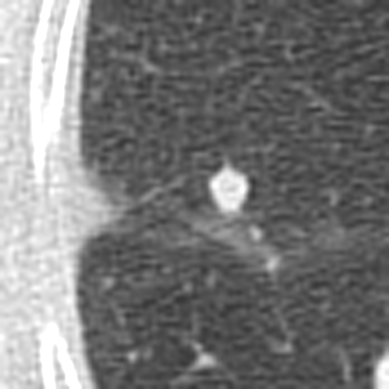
Thoracic CT, magnified transverse slice, lung window (level -600, width 1600 HU).
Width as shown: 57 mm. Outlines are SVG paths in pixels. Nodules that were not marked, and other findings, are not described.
Description: Solid nodule in the lung, surrounded by aerated lung, about 8 by 6 mm. It is of uniform soft-tissue density and hides the vessels within it. Its outline runs through M225 163L210 188L215 203L236 214L245 206L249 181Z.
IMPRESSION: Solid nodule in the lung, 8 mm.